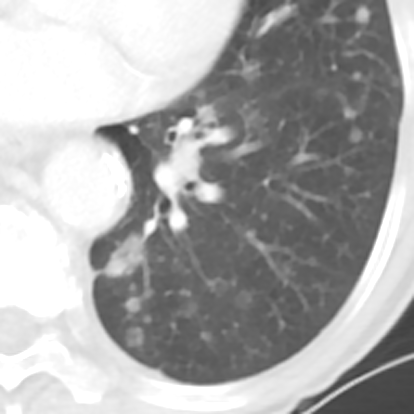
Thoracic CT, enlarged transverse slice, lung window (level -600, width 1600 HU).
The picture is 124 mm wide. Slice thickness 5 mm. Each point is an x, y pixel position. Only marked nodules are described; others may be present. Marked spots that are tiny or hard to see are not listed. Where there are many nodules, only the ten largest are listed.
FINDINGS: This slice shows at least 12 nodules. (1) Nodule, 16 x 8 mm, at (127, 263). (2) 5 mm nodule, at (131, 306). (3) Nodule, 6 mm, at (134, 336). (4) Nodule, 3 mm, at (199, 94). (5) Nodule, 6 mm, at (208, 115). (6) 8 x 6 mm nodule, at (250, 72). (7) Nodule, 4 x 2 mm, at (352, 113). (8) Nodule, 4 mm, at (357, 135). (9) Nodule, 4 mm, at (357, 75). (10) Nodule, 7 x 5 mm, peripheral, at (360, 18).
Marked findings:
Multiple pulmonary nodules, up to 16 mm here.